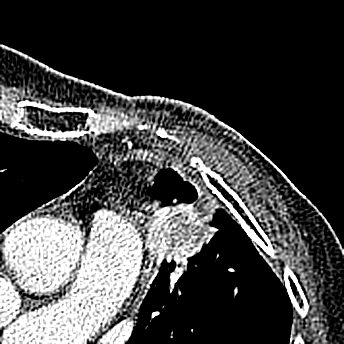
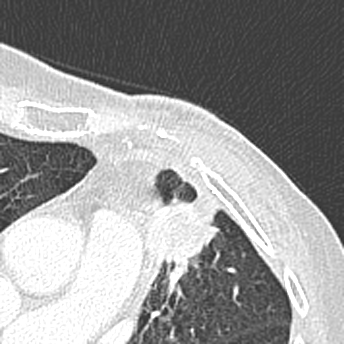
Thoracic CT, magnified axial image, mediastinal window, then lung window.
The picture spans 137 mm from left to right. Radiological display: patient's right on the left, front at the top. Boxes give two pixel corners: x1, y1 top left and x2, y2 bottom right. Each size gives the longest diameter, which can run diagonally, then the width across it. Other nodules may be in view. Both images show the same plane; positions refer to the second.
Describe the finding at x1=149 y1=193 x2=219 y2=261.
Solid mass, about 32 by 23 mm. It is of soft-tissue attenuation, about 100 HU.